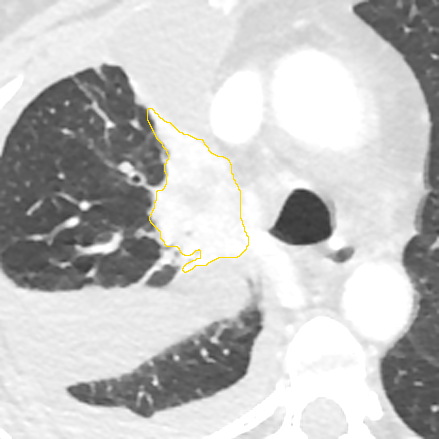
CT of the lungs, magnified axial slice, lung window settings.
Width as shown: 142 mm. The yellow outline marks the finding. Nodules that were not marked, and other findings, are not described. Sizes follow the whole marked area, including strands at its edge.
There is a lobulated or irregular solid mass in the lung, against the mediastinum or hilum, measuring about 5.5 x 3.1 cm. It is of uniform soft-tissue density and hides the vessels within it.